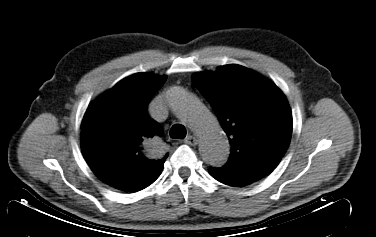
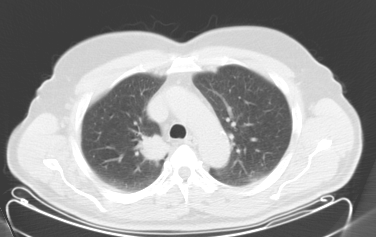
CT of the lungs, transverse slice, shown in a soft-tissue window and a lung window.
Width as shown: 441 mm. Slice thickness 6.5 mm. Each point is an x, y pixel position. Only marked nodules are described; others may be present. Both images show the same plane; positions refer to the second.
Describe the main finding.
This slice shows a solid mass of about 4.4 x 3.9 cm in the right upper lobe, abutting the mediastinal or hilar structures.
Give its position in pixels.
Location on the image: (154, 148).